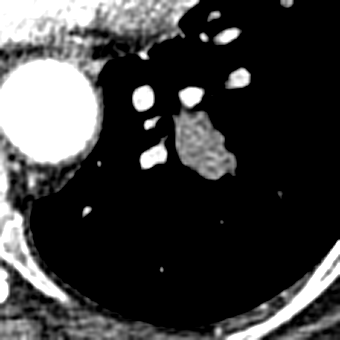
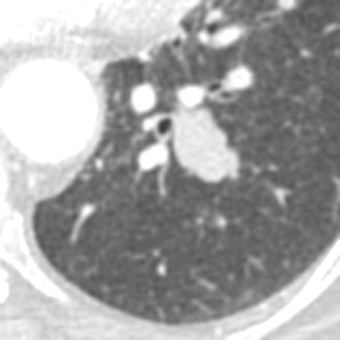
Thoracic CT, several views of one nodule.
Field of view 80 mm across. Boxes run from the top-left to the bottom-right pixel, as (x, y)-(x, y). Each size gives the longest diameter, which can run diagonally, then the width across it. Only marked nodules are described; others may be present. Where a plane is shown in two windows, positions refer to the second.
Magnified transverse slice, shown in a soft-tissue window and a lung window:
Solid nodule in the lung, away from the chest wall, about 2.0 x 1.3 cm. It is of uniform soft-tissue density and hides the vessels within it. It is of soft-tissue attenuation, about 50 HU. Position: (174, 108)-(240, 185).
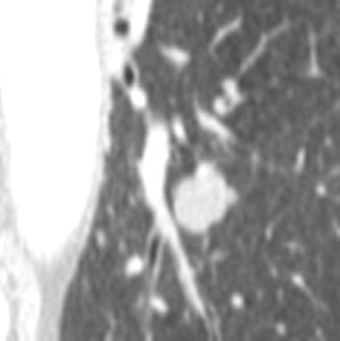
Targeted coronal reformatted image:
There are two pulmonary nodules on this plane. (1) 1.6 x 1.3 cm solid nodule, within (175, 171)-(229, 233). (2) 0.5 x 0.3 cm nodule, within (231, 73)-(243, 93).
Conclusion: These slices show multiple nodules.